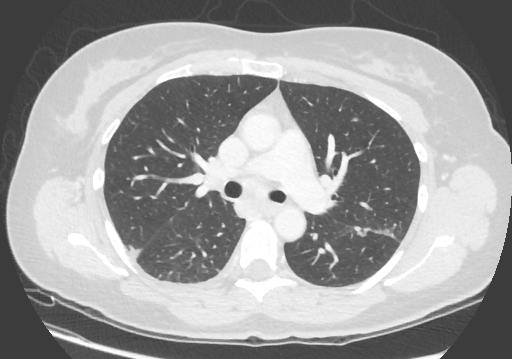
CT of the lungs with intravenous contrast, series of six axial images, cranial to caudal, lung window settings.
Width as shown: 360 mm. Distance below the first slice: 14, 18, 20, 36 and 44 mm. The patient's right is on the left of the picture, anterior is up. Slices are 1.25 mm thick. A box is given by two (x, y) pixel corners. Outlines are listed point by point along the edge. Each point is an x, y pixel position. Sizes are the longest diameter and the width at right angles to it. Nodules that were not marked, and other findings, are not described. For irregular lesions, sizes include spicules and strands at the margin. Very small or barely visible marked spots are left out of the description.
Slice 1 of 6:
This slice shows at least three nodules. (1) 12 by 8 mm cluster of touching nodules or irregular nodule in the right lung, posterior, in contact with the chest wall pleura, within (130, 245)-(141, 261). (2) Cluster of touching nodules or irregular nodule, 12 by 7 mm, in the left lung, within (355, 227)-(372, 237). (3) 14 by 5 mm solid lesion in the left lung, within (376, 229)-(394, 238).
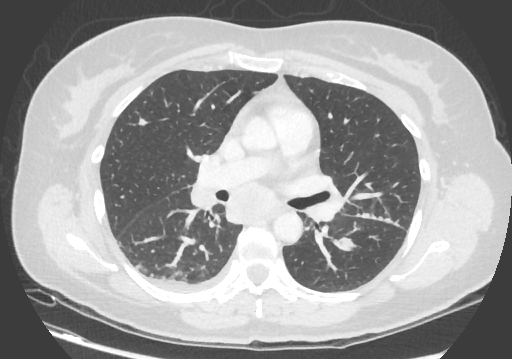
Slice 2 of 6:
This slice shows at least three lesions. (1) 7 by 4 mm nodule in the right lung, anterior, within (139, 118)-(148, 126). (2) 11 by 7 mm nodule in the left lung, posteriorly, within (342, 239)-(356, 248). (3) 30 by 5 mm elongated opacity in the left lung, outline (357, 215) (365, 219) (379, 220) (398, 226) (395, 222) (388, 218) (384, 220) (383, 217) (376, 218) (373, 214) (371, 217) (369, 214).
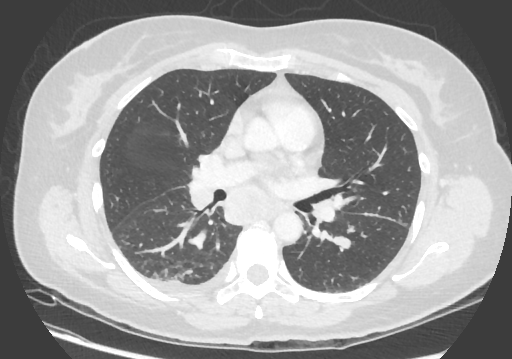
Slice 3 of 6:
An ovoid nodule is seen in the left lung, posterior, surrounded by aerated lung; it measures about 14 by 9 mm on this slice. Its bounding box is (333, 236)-(350, 249).
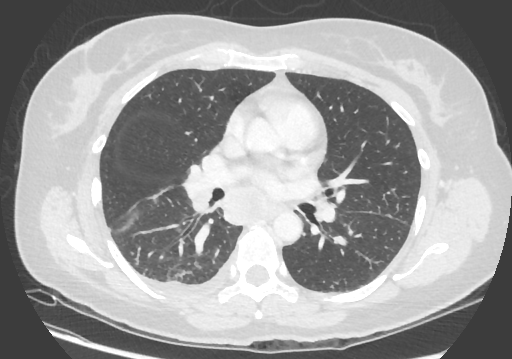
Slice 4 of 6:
This slice shows at least two lesions. (1) Irregular mass or group of merging nodules, 38 by 24 mm, in the right lung, posteriorly, within (195, 191)-(247, 224). (2) 11 by 7 mm nodule in the left lung, posterior, within (333, 237)-(346, 246).
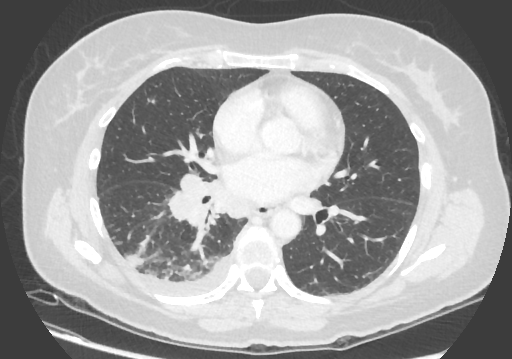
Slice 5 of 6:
At least three lesions are seen on this slice. (1) Nodule, 3 mm, in the right lung, anteriorly, at (152, 99). (2) 73 by 46 mm group of merging nodules or irregular mass in the right lung, posteriorly, within (126, 235)-(229, 295). (3) Group of merging nodules or irregular mass, 41 by 39 mm, in the right lung, posterior, within (168, 175)-(221, 229).
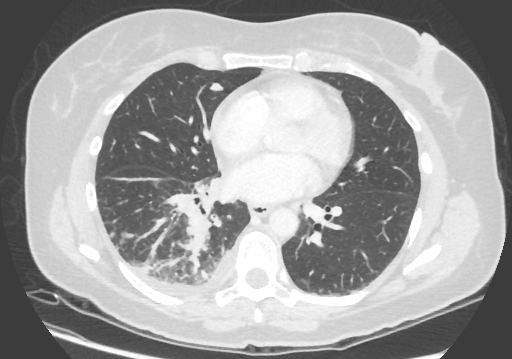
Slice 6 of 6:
At least four lesions are seen on this slice. (1) 5 mm nodule in the right lung, posteriorly, at (112, 234). (2) 10 by 7 mm irregular nodule or cluster of touching nodules in the right lung, posterior, within (119, 233)-(131, 243). (3) 70 by 40 mm group of merging nodules or irregular mass in the right lung, posteriorly, outline (220, 179) (197, 183) (194, 192) (168, 201) (186, 219) (186, 234) (192, 240) (179, 245) (192, 253) (188, 258) (196, 275) (209, 228) (221, 225) (216, 217) (210, 222) (208, 217). (4) Nodule, 10 by 6 mm, in the right lung, anteriorly, peripheral, within (210, 83)-(224, 92).
Conclusion: Multiple pulmonary lesions in both lungs.